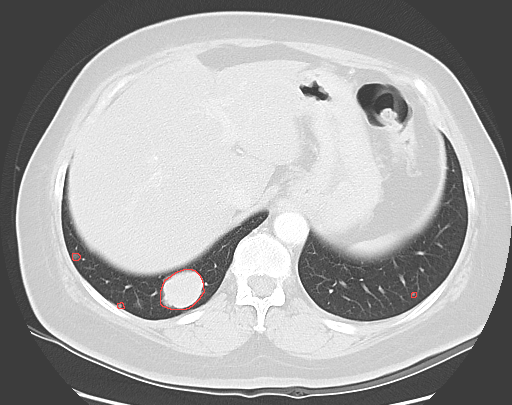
Chest CT, axial slice, lung window.
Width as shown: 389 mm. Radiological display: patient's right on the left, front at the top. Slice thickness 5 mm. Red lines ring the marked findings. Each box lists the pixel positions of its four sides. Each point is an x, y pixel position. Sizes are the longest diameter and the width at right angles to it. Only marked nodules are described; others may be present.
On this image: This slice shows four pulmonary lesions. (1) 5 mm nodule in the right lower lung, within left=73, top=254, right=79, bottom=259. (2) Nodule, 5 mm, in the lower zone of the right lung, posteriorly, abutting the pleura, at (119, 305). (3) Solid mass, 36 x 27 mm, in the right lower lobe, posteriorly, subpleural, within left=161, top=270, right=203, bottom=308. (4) Nodule, 4 mm, in the left lower zone, posteriorly, peripheral, at (414, 294).
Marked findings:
Multiple pulmonary lesions in both lungs, up to 36 mm here.